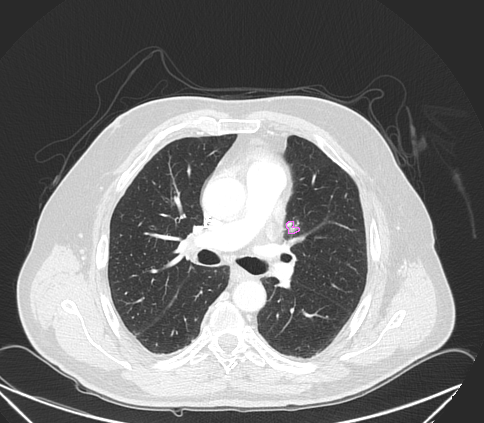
CT of the lungs with intravenous contrast, axial image, lung window (level -550, width 1400 HU).
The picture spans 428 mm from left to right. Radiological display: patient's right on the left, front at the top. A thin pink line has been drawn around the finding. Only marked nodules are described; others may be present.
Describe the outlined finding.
There is an irregular nodule or cluster of touching nodules in the left lung, abutting the mediastinal or hilar structures, measuring about 11 x 10 mm.